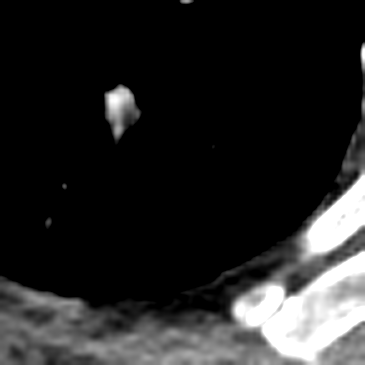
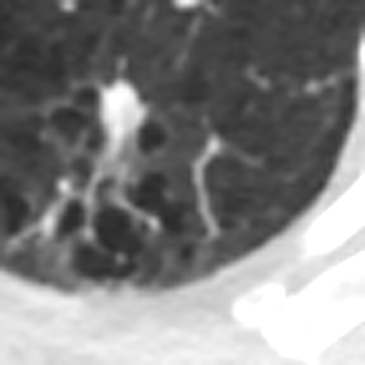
Chest CT, one nodule in several planes.
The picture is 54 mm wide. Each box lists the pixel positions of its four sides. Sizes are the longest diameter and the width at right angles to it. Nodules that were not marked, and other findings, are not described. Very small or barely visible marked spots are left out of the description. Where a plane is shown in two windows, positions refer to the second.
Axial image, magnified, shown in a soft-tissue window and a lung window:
Solid nodule in the lung, surrounded by aerated lung, about 1.1 x 0.7 cm. It lies within left=101, top=81, right=146, bottom=156.
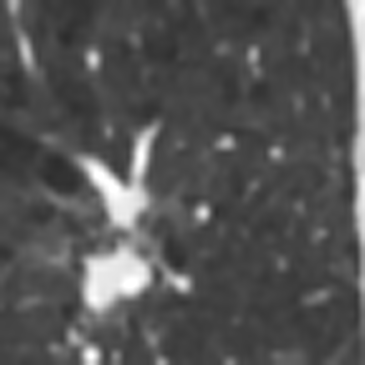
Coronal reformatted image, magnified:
Solid nodule in the lung, about 0.8 x 0.7 cm. Its bounding box is left=101, top=183, right=150, bottom=222.
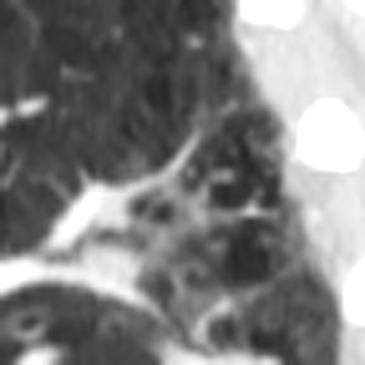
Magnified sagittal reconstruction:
A solid nodule is seen in the lung; it measures about 0.9 x 0.7 cm on this plane. It lies within left=80, top=183, right=141, bottom=222.
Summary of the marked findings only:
Solid nodule in the lung. It has a volume of about 250 mm³ and a craniocaudal extent of 6 mm.